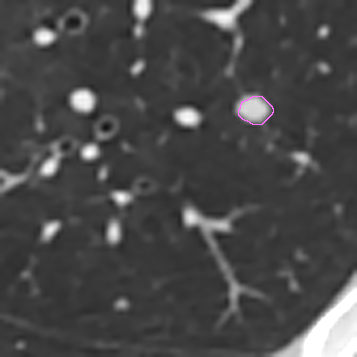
Chest CT, magnified transverse slice, lung window (level -450, width 1500 HU).
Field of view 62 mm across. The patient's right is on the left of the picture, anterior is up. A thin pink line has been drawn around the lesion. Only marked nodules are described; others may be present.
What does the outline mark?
A solid nodule is seen in the lung; it measures about 6 by 4 mm on this slice.